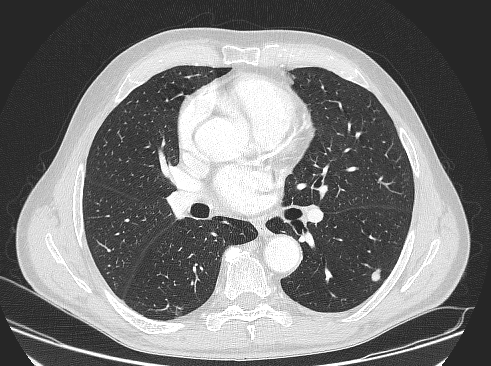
CT of the chest with intravenous contrast, an overview slice, then enlarged views.
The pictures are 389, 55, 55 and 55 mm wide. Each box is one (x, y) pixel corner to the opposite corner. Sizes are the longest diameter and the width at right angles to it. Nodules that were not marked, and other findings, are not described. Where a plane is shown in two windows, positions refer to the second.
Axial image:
This slice shows a solid nodule of about 12 x 8 mm in the left mid lung, posteriorly, subpleural. It lies within (371, 269) to (380, 282).
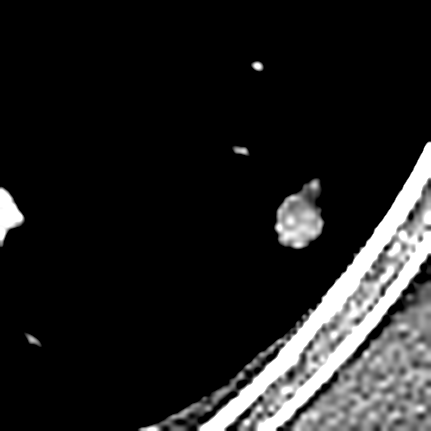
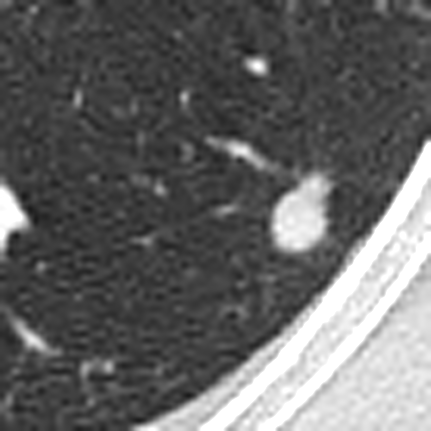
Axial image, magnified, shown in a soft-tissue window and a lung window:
This slice shows a solid nodule of about 12 x 8 mm in the lung, subpleural. It lies within (269, 175) to (330, 261).
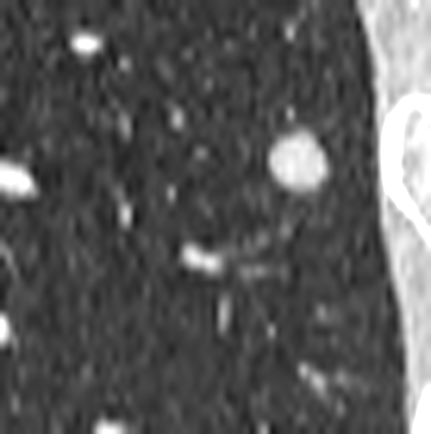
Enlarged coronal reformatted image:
There is a solid nodule in the lung, measuring about 8 mm. Location on the image: (270, 138) to (330, 186).
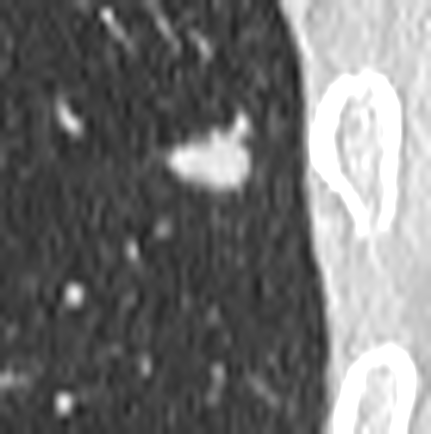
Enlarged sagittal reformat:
A solid nodule is seen in the lung; it measures about 10 x 8 mm on this plane. Its bounding box is (179, 138) to (252, 186).
IMPRESSION: Solid nodule in the left mid zone. It is 12 x 8 mm at its widest and spans 6 mm craniocaudally.